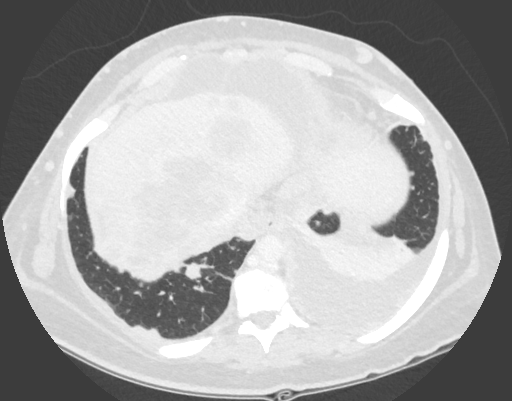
CT of the chest, contrast-enhanced, seven axial slices from top to bottom, lung window settings.
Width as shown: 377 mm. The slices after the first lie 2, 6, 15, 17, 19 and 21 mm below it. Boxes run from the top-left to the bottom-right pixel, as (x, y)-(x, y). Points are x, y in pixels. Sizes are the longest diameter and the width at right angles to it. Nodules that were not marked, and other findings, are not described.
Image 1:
This slice shows two pulmonary nodules. (1) Lung nodule, 12 x 7 mm, in the right lower lung, in contact with the chest wall pleura, within (66, 184)-(75, 200). (2) Lung nodule, 15 x 12 mm, in the right lower zone, within (185, 264)-(202, 280).
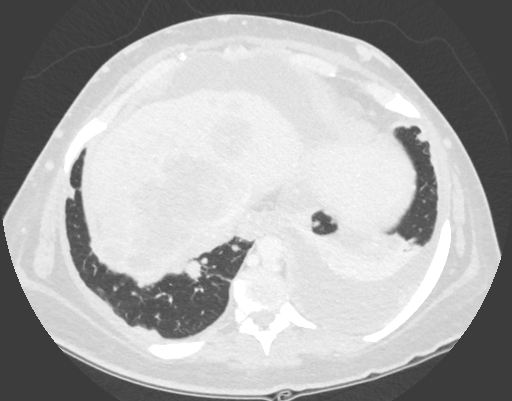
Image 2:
There are four pulmonary nodules on this slice. (1) Lung nodule, 7 mm, in the lower zone of the right lung, within (67, 188)-(74, 197). (2) Lung nodule, 19 x 16 mm, in the right lower zone, within (184, 258)-(206, 281). (3) Lung nodule, 7 x 5 mm, within (231, 244)-(241, 251). (4) Lung nodule, 5 mm, in the left lower zone, posterior, within (313, 222)-(319, 226).
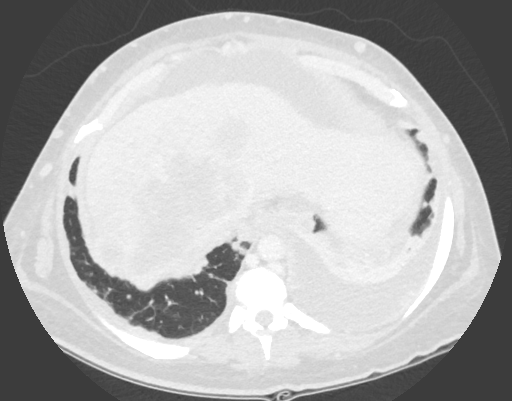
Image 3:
There is a lung nodule in the lung, abutting the pleura, measuring about 13 x 9 mm. Its bounding box is (231, 241)-(247, 255).
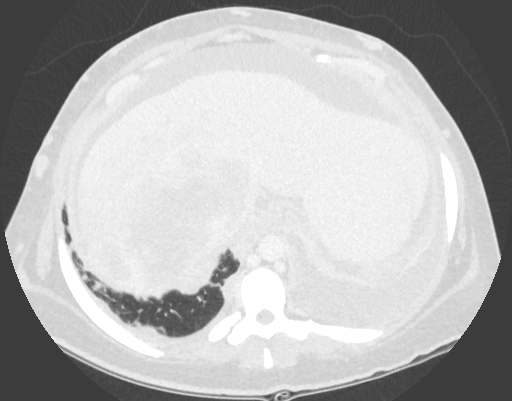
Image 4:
This slice shows two pulmonary nodules. (1) Lung nodule, 5 x 3 mm, in the right lower zone, abutting the pleura, at (85, 277). (2) 8 x 5 mm lung nodule in the right lower zone, within (94, 282)-(101, 291).
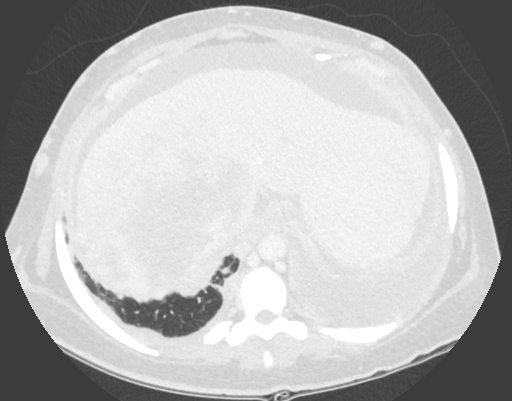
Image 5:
There is a lung nodule in the right lower zone, measuring about 9 x 6 mm. Location on the image: (221, 266)-(230, 274).
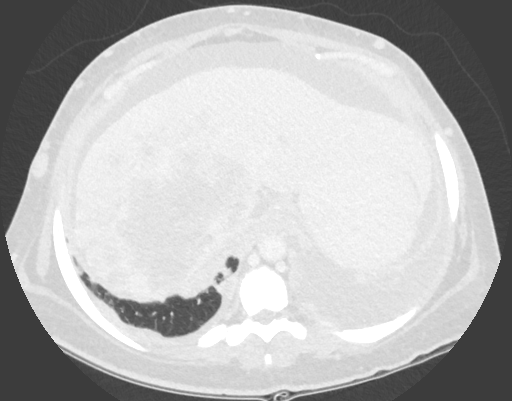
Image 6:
There is a lung nodule in the right lower lung, measuring about 9 x 7 mm. Location on the image: (225, 267)-(234, 278).
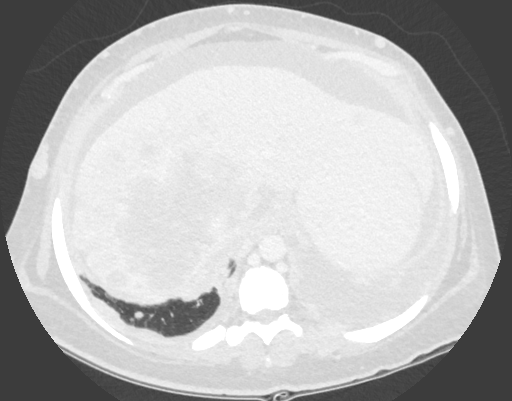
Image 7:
This slice shows a cluster of touching nodules or irregular nodule of about 12 x 6 mm in the lower zone of the right lung. It lies within (130, 312)-(144, 321).
IMPRESSION: These slices show multiple nodules in both lungs.